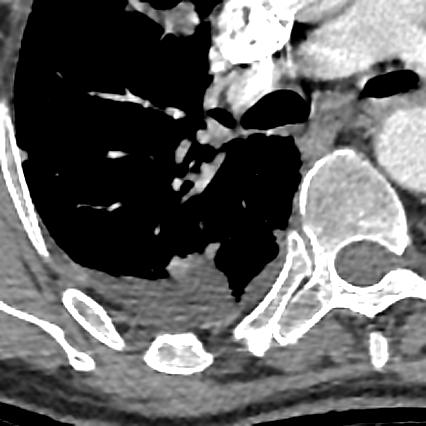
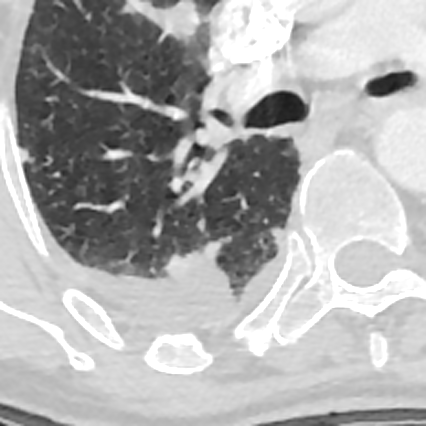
Thoracic CT, magnified axial slice, mediastinal window, then lung window.
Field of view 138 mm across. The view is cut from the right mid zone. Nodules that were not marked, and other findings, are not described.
- Findings: This slice shows a solid nodule of about 2.6 x 2.2 cm in the mid zone of the right lung.
- Appearance: It is dense throughout, with no ground-glass part.
- Impression: Solid nodule in the mid zone of the right lung, 2.6 cm.